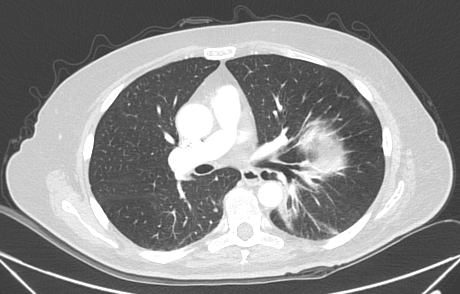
Thoracic CT, axial slice, lung window settings.
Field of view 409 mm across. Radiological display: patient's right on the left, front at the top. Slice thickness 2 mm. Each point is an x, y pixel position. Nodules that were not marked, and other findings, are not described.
Findings: A pulmonary nodule is seen in the right mid lung, posterior; it measures about 5 mm on this slice. Position: (216, 210).
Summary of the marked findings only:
Right mid lung: pulmonary nodule, 4 mm in average diameter.